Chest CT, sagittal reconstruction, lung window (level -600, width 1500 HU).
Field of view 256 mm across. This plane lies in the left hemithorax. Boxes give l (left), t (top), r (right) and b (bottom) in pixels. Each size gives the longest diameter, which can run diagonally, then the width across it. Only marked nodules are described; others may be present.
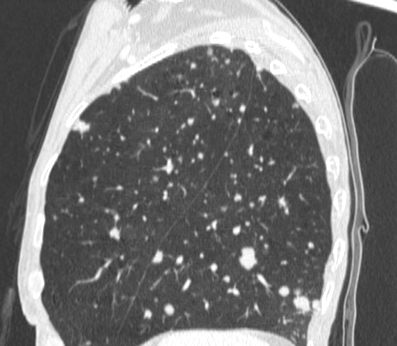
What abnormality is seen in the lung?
Solid lung nodule in the left lower lobe, posteriorly, about 14 x 12 mm.
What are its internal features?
It is of uniform soft-tissue density and hides the vessels within it.
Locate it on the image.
Its bounding box is l=241, t=248, r=256, b=267.